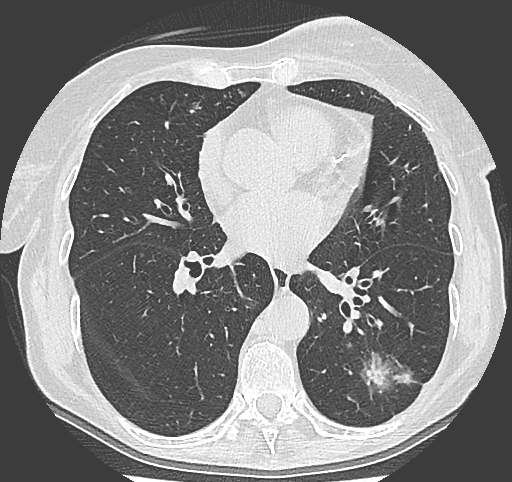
Thoracic CT, five axial slices from top to bottom, lung window settings.
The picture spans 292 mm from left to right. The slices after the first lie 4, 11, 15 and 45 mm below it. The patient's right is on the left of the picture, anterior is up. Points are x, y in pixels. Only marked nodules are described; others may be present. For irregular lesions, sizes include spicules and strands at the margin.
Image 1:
There is a mass in the left lung, posteriorly, measuring about 29 by 18 mm. It is larger on the slices below. Location on the image: (380, 369).
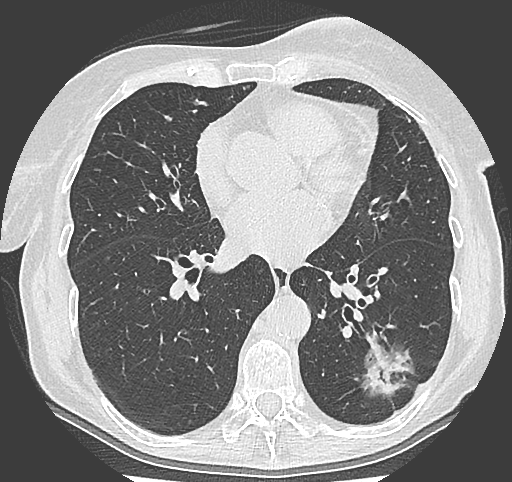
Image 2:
At this level it is about 35 by 30 mm. It lies at (381, 363).
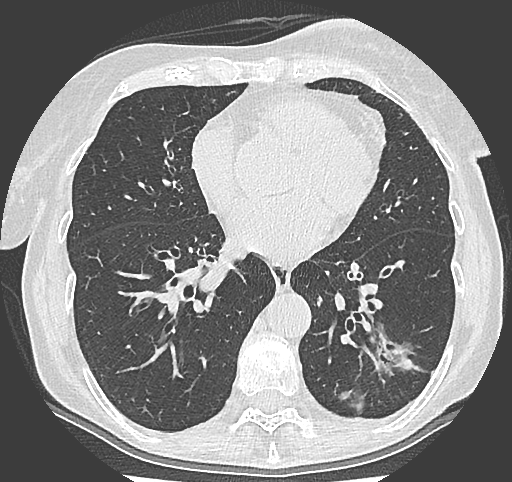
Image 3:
The mass measures about 24 by 21 mm here. It is larger on the slices above. Position: (400, 358).
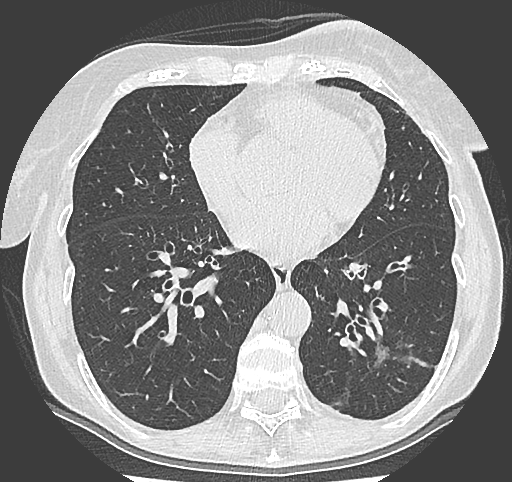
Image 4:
The mass measures about 14 by 10 mm here. It is larger on the slices above. It lies at (383, 352).
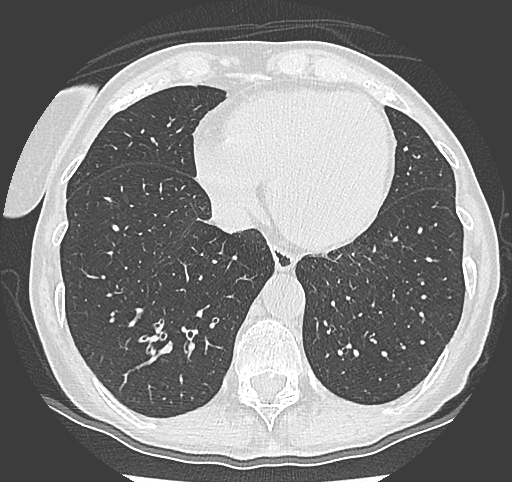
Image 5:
No nodule is marked on this slice.
IMPRESSION: Part-solid mass in the left lung, up to 35 mm on these images.